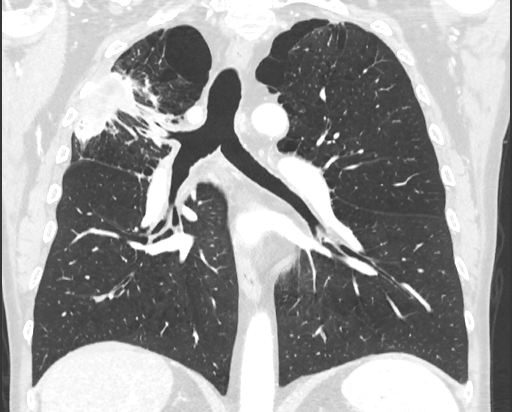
Thoracic CT, contrast-enhanced, coronal reformat, lung window (level -600, width 1500 HU).
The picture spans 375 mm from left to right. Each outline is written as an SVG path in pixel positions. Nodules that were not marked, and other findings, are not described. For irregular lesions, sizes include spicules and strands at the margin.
Description: An irregular solid lung mass is seen in the right upper lobe; it measures about 62 x 43 mm on this plane. Its edge follows M131 76L110 73L96 100L88 102L75 127L76 137L85 141L101 134L119 112L135 116L155 112L134 99L139 87Z.
Conclusion: 62 mm solid lung mass in the right upper lobe. A lung mass over 3 cm is treated as cancer until proven otherwise and usually needs PET/CT and tissue sampling.